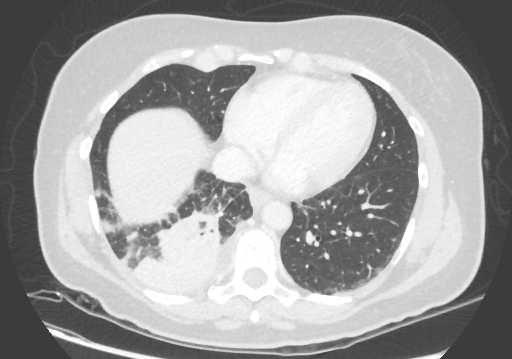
Chest CT, transverse slice, lung window settings.
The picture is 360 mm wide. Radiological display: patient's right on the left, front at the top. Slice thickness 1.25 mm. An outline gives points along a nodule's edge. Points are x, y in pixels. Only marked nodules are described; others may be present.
Findings: Two lesions are seen on this slice. (1) 5 mm pulmonary nodule in the right lung, at (98, 191). (2) Solid mass, 79 by 52 mm, in the right lung, posterior, outline 223,215 210,205 196,208 189,218 154,235 160,252 156,258 144,255 132,266 129,249 122,262 146,286 188,292 211,273.
Summary: Two pulmonary lesions in the right lung, the largest 79 mm on this slice.